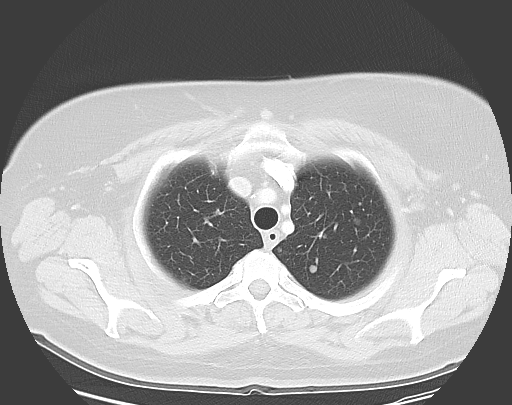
Thoracic CT, axial slice, lung window settings.
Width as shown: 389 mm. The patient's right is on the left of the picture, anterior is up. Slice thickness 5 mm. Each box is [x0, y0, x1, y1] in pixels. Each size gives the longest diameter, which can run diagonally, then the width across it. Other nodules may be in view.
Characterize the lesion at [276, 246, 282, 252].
Nodule, about 5 mm.
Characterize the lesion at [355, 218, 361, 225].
Nodule in the left upper zone, about 6 mm.
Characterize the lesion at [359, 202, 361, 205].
Nodule in the upper zone of the left lung, away from the chest wall, about 3 mm.